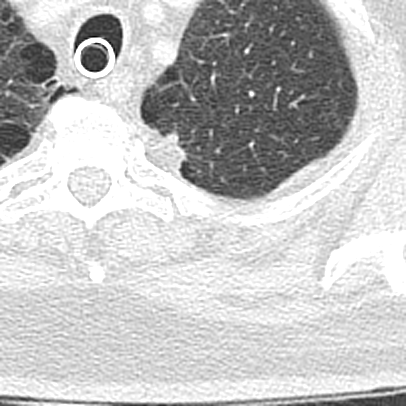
CT of the chest, axial image, magnified, lung window settings.
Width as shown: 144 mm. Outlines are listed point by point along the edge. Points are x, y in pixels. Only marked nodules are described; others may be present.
On this image: A solid nodule is seen in the lung; it measures about 21 x 12 mm on this slice. Its edge follows 143,125 145,141 153,154 163,164 179,173 186,161 186,152 178,143 178,134 169,133 164,137 160,131.